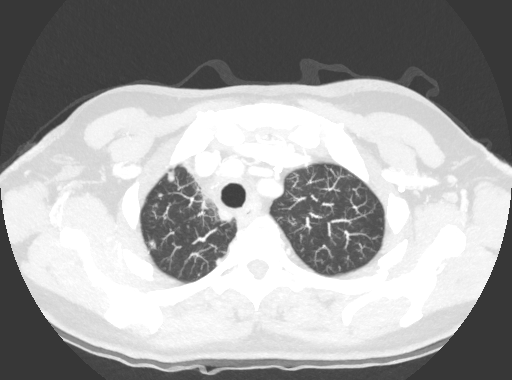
Chest CT with intravenous contrast, 10 mm axial MIP, lung window.
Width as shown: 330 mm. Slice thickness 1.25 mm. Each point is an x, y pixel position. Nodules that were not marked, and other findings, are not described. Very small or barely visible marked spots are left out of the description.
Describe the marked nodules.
At least four nodules are seen on this projection. (1) Irregular nodule or cluster of touching nodules, 13 by 7 mm, in the right upper lung, at (152, 245). (2) Pulmonary nodule, 4 mm, in the right upper zone, anterior, at (161, 195). (3) 8 by 5 mm solid pulmonary nodule in the right upper lobe, anterior, at (172, 178). (4) Solid pulmonary nodule, 12 by 8 mm, in the right upper lobe, at (224, 216).